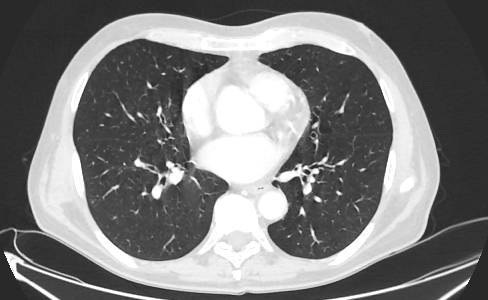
Chest CT, contrast-enhanced, seven axial slices from top to bottom, lung window.
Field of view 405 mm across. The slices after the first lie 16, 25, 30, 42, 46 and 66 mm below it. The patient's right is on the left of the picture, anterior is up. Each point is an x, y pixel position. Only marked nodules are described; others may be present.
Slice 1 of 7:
A nodule is seen in the right lung, posterior, close to the pleura; it measures about 3 mm on this slice. Distance to the pleura is about 4 mm. Location on the image: (93, 202).
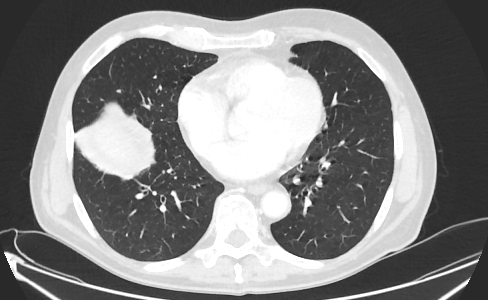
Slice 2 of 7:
This slice shows a nodule of about 3 mm in the right lower lung, anteriorly. Position: (196, 56).
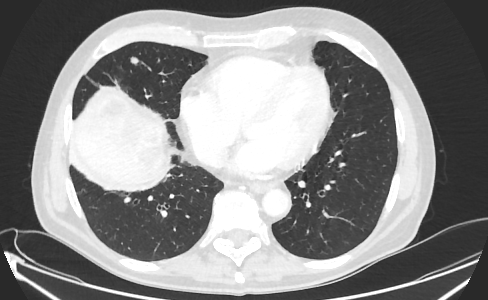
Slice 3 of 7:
A solid nodule is seen in the right lower lung, anteriorly; it measures about 8 mm on this slice. Position: (135, 61).
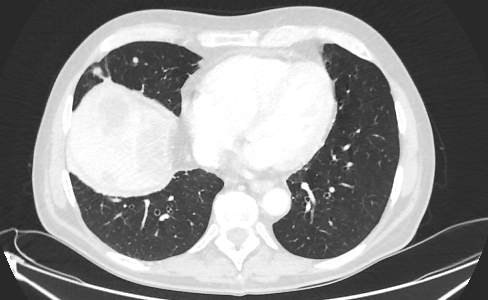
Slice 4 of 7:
Solid nodule in the right lower lung, anterior, about 6 mm. Position: (135, 59).
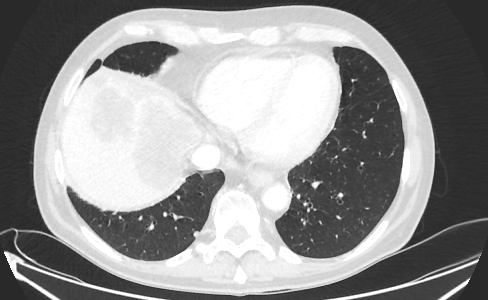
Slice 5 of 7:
A solid nodule is seen in the right lower lobe, posteriorly; it measures about 6 x 4 mm on this slice. Position: (196, 233).
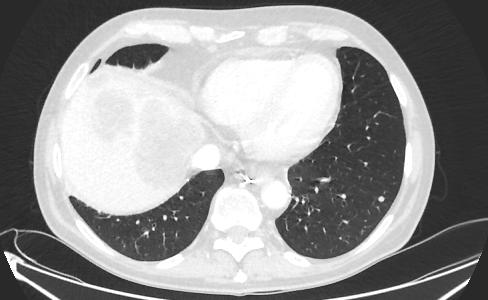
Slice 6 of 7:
Nodule in the lower zone of the left lung, posterior, peripheral, about 6 mm. It lies about 6 mm from the chest wall pleura. It lies at (381, 200).
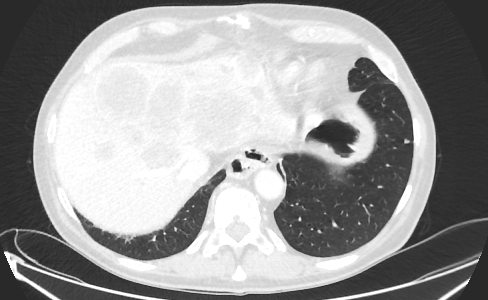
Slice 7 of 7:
This slice shows a nodule of about 4 mm in the left lower lung. Position: (407, 141).
Conclusion: These slices show multiple nodules in both lungs.